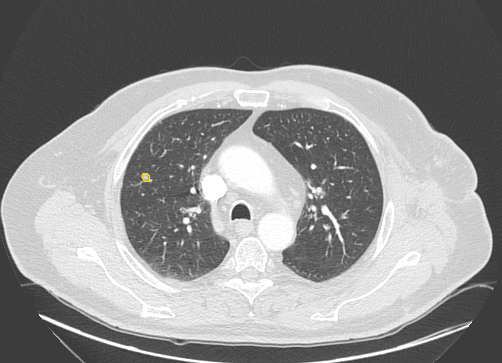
Chest CT, contrast-enhanced, axial slice, lung window (level -600, width 1600 HU).
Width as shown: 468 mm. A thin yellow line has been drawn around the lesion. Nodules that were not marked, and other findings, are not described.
{"findings": "An ovoid pulmonary nodule is seen in the right upper zone, surrounded by aerated lung; it measures about 7 x 5 mm on this slice.", "impression": "Pulmonary nodule in the right upper zone, mean diameter 6 mm."}